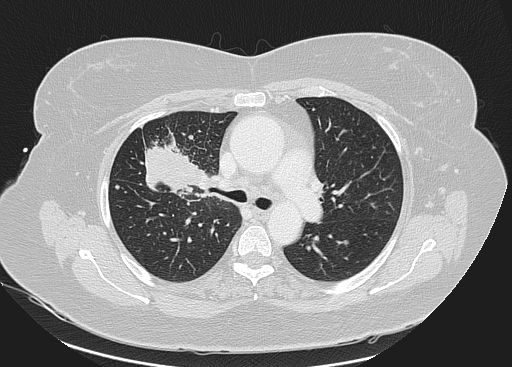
CT of the lungs, contrast-enhanced, transverse slice, lung window settings.
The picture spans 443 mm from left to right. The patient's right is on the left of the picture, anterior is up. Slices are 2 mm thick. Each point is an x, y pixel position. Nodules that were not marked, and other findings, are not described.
There are five pulmonary lesions on this slice. (1) 5 mm pulmonary nodule in the right lung, close to the pleura, at (117, 187). (2) Solid mass, 65 x 53 mm, in the right lung, at (166, 166). (3) 5 mm pulmonary nodule in the right lung, anteriorly, away from the chest wall, at (190, 137). (4) 3 mm pulmonary nodule in the left lung, anterior, peripheral, at (313, 109). (5) Pulmonary nodule, 6 mm, in the left lung, posterior, away from the chest wall, at (347, 242).